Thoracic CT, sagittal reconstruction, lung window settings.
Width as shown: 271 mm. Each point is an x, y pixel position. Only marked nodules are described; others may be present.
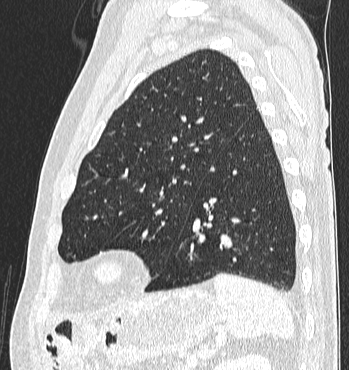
- Findings: There is a nodule in the lung, measuring about 4 mm.
- Position: (212, 168).